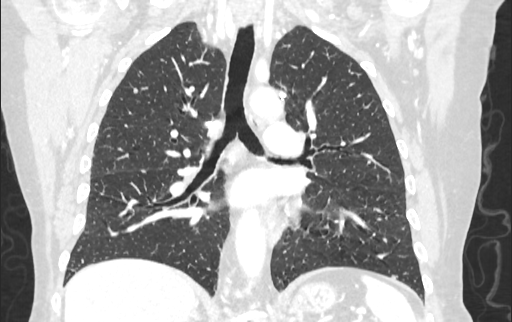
Thoracic CT, contrast-enhanced, coronal reconstruction, lung window settings.
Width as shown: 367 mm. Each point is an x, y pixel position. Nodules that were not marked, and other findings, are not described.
FINDINGS: This plane shows a nodule of about 4 mm in the right upper lobe. Position: (136, 91).